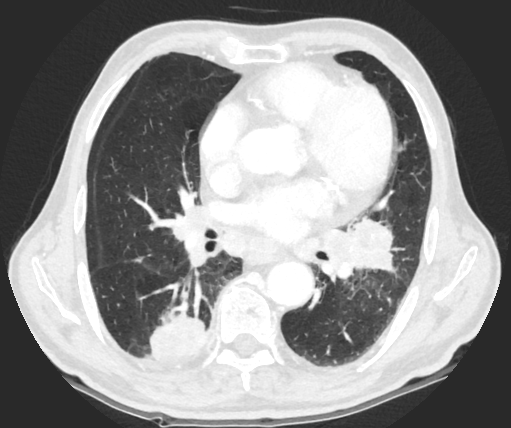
Chest CT, contrast-enhanced, four axial slices from top to bottom, lung window settings.
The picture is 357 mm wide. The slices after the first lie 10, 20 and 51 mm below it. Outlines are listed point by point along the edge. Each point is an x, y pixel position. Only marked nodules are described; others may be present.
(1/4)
This slice shows two pulmonary lesions. (1) 44 x 33 mm solid mass in the right mid zone, posterior, outline 211,332 205,332 199,320 188,318 184,314 171,316 172,321 157,329 151,336 153,355 156,359 169,363 183,362 196,353. (2) Solid mass, 53 x 45 mm, in the left mid lung, abutting the mediastinal or hilar structures, outline 389,230 365,218 354,226 356,231 327,233 324,249 330,260 323,264 334,270 341,267 392,270.
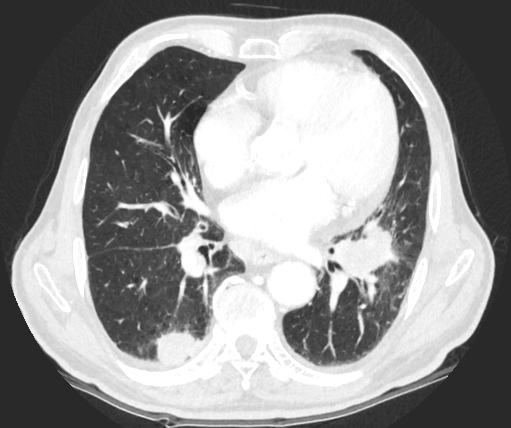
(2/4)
This slice shows two pulmonary lesions. (1) Solid mass, 35 x 22 mm, in the right mid lung, posterior, outline 158,356 162,363 165,364 182,363 186,356 190,357 193,351 201,347 205,341 197,342 191,339 186,334 173,333 170,335 166,335 158,339. (2) 43 x 31 mm solid mass in the left mid lung, outline 386,232 373,228 365,239 354,242 347,239 335,246 333,257 345,267 349,276 359,276 362,279 371,275 369,271 391,256 390,236.
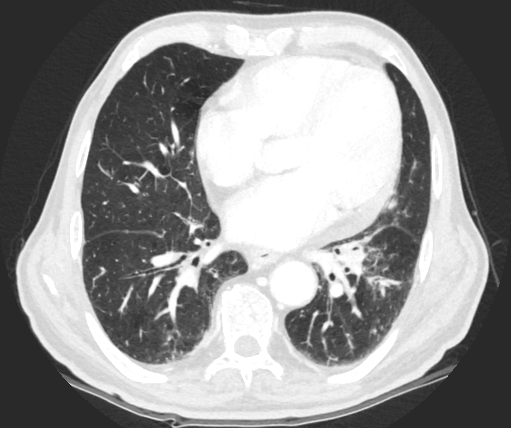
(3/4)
This slice shows a solid mass of about 18 x 16 mm in the left mid lung. Outline: 344,248 341,250 341,252 346,257 346,265 349,265 352,271 354,271 360,267 360,263 364,255 361,250 351,251 349,248.
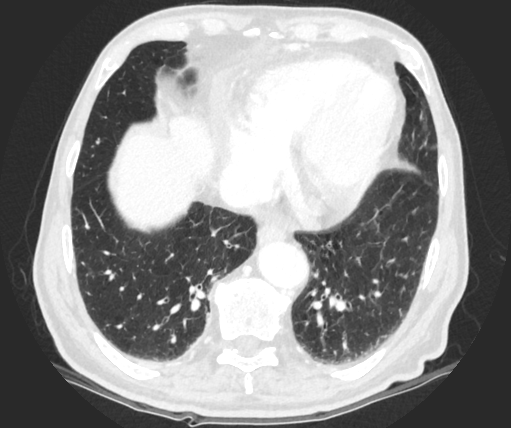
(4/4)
No nodule is recorded at this level.
IMPRESSION: These slices show two lesions, one in each lung.